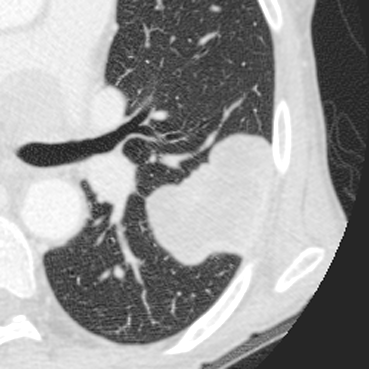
CT of the lungs, targeted axial slice, lung window (level -500, width 1500 HU).
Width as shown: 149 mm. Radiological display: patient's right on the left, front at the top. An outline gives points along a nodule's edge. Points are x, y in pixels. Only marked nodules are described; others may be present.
On this image: This slice shows a solid mass of about 61 x 44 mm in the lung, against the costal pleura. Its outline runs through (263, 139) (239, 134) (224, 139) (189, 177) (147, 198) (149, 223) (164, 250) (191, 266) (220, 251) (240, 256) (247, 251) (265, 220) (272, 189) (271, 146).
Summary: 61 mm solid mass in the lung.